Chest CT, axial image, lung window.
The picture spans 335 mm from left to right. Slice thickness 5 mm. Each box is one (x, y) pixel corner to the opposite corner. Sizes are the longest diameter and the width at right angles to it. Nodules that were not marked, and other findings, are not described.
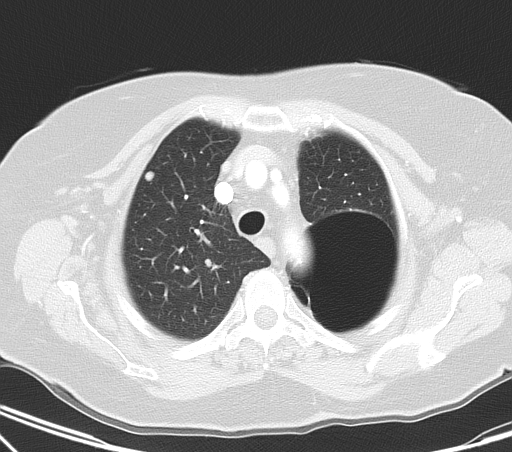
Description: There are two pulmonary nodules on this slice. (1) Pulmonary nodule, 8 mm, in the right upper zone, anterior, within (145, 171) to (155, 182). (2) Pulmonary nodule, 7 by 5 mm, in the right upper lung, away from the chest wall, within (205, 259) to (212, 268).
Impression: Multiple pulmonary nodules in the right lung, up to 8 mm here.